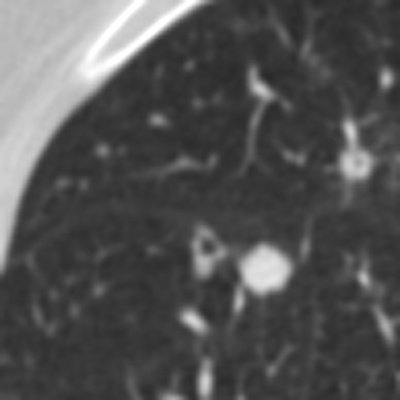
Thoracic CT, magnified transverse slice, lung window settings.
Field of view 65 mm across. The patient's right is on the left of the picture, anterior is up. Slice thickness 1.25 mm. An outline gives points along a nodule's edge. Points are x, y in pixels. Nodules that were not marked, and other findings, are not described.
- Findings: This slice shows two pulmonary nodules. (1) Solid nodule, 9 mm, surrounded by aerated lung, outline 247,249 235,271 236,283 246,292 273,296 288,280 287,261 271,247. (2) Nodule, 6 mm, away from the chest wall, outline 348,153 343,175 369,180 374,163 364,153.
- Impression: Multiple pulmonary nodules, up to 9 mm here.